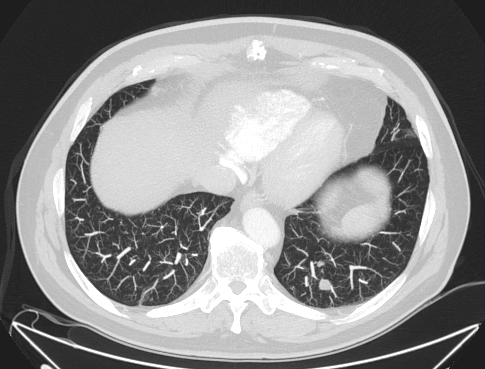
Thoracic CT with intravenous contrast, axial maximum intensity projection, 12 mm slab, lung window.
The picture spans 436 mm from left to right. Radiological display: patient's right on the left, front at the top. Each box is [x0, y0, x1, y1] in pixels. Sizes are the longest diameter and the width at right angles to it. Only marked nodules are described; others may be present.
FINDINGS: Two nodules are seen on this projection. (1) Nodule, 8 by 6 mm, in the left lower zone, posteriorly, within [317, 260, 324, 267]. (2) 13 by 11 mm solid nodule in the left lower lobe, posterior, within [319, 278, 331, 290].
Conclusion: Two pulmonary nodules in the left lung, the largest 13 mm on this projection.